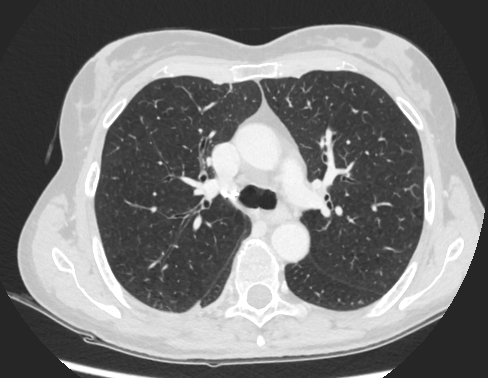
Thoracic CT with intravenous contrast, axial slice, lung window (level -500, width 1500 HU).
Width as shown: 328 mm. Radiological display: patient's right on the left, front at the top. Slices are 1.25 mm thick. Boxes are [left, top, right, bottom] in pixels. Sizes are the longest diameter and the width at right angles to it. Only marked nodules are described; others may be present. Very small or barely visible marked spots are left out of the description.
A nodule is seen in the left lung, posterior; it measures about 5 x 3 mm on this slice. Its bounding box is [357, 300, 364, 304].